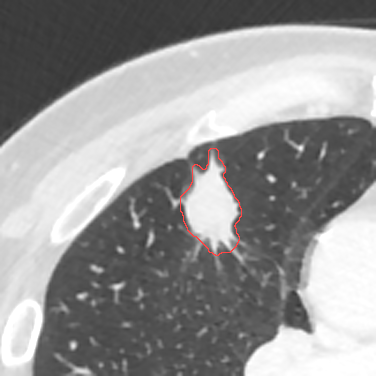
CT of the chest, enlarged axial slice, lung window.
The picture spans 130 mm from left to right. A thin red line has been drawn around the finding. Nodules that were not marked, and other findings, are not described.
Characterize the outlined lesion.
There is a solid mass in the lung, measuring about 36 x 20 mm.
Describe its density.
It is dense throughout, with no ground-glass part.